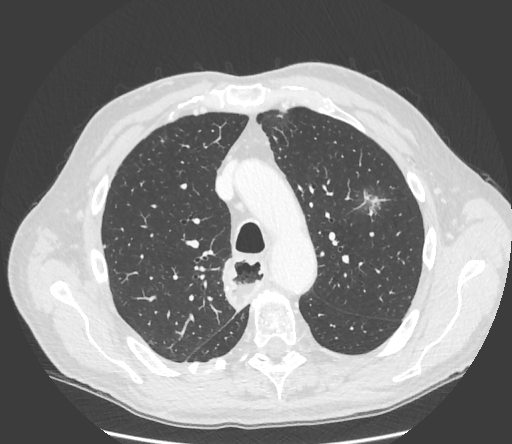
CT of the chest, transverse slice through the upper lungs, lung window (level -600, width 1600 HU).
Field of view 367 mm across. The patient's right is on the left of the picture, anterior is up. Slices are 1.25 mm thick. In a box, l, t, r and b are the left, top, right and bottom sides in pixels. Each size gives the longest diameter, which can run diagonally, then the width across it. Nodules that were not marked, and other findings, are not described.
{"findings": "There is a nodule in the left upper lobe, measuring about 12 x 7 mm.", "position": "Its bounding box is l=365, t=191, r=378, b=203."}